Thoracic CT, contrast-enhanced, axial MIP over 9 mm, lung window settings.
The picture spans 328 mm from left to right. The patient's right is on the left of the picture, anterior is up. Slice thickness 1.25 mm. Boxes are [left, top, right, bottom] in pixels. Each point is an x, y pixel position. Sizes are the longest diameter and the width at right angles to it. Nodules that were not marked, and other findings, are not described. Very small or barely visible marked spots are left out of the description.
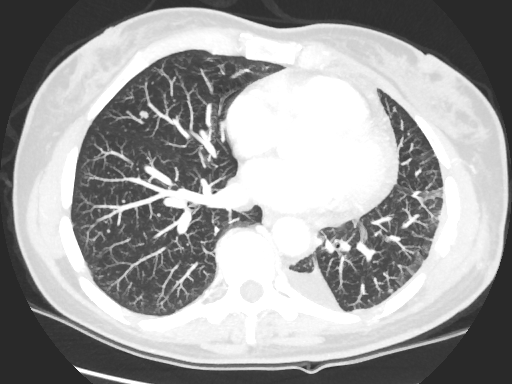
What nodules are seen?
At least two nodules are seen on this projection. (1) Pulmonary nodule, 0.3 x 0.3 cm, in the right lower lung, at (108, 230). (2) 0.7 x 0.5 cm solid pulmonary nodule in the right lung, anteriorly, within [139, 111, 149, 118].